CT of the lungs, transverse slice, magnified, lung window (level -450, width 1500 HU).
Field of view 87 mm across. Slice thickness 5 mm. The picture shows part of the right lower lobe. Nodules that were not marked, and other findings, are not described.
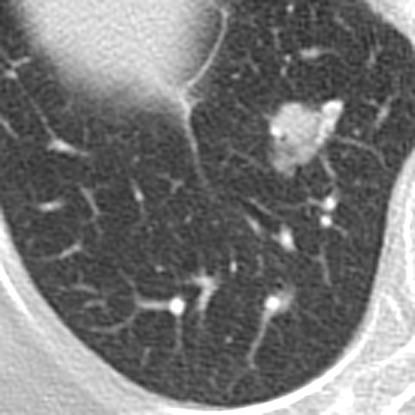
There is a solid nodule in the right lower lobe, surrounded by aerated lung, measuring about 17 x 12 mm. It is dense throughout, with no ground-glass part.